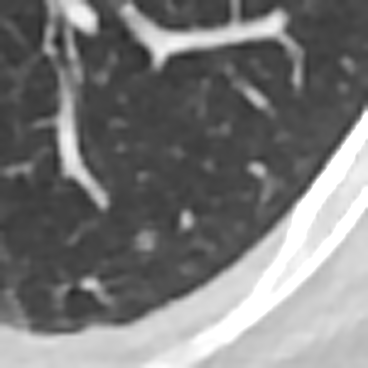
Thoracic CT, targeted transverse slice, lung window settings.
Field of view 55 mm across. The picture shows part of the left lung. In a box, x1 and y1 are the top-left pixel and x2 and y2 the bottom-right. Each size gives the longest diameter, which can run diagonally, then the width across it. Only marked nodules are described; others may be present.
{"findings": "Nodule in the left lung, about 3 mm.", "position": "x1=138 y1=231 x2=156 y2=249."}